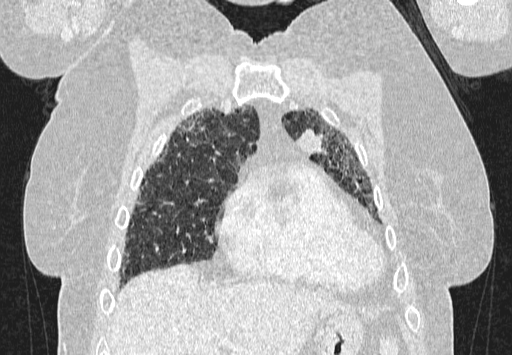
CT of the chest, contrast-enhanced, coronal reconstruction, lung window.
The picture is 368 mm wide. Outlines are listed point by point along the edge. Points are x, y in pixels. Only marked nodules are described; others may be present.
Findings: A solid nodule is seen in the left lung; it measures about 2.0 x 1.8 cm on this plane. It is dense throughout, with no ground-glass part. Outline: 307,129 298,138 297,141 300,143 301,148 305,148 308,150 309,154 313,152 320,152 323,135 319,132 315,132 312,129.
IMPRESSION: Solid nodule in the left lung, 2.0 cm.